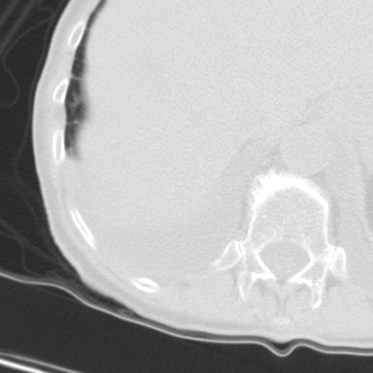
CT of the lungs, enlarged transverse slice, lung window (level -500, width 1500 HU).
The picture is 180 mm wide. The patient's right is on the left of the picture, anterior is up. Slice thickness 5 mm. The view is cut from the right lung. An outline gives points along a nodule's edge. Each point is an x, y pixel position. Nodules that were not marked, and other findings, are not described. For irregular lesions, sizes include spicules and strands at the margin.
Irregular mass or group of merging nodules in the right lung, about 8.8 x 6.1 cm. Outline: 68,162 70,192 88,225 116,261 142,274 178,276 196,270 237,229 241,179 224,186 199,216 145,231 105,231 92,208 87,170.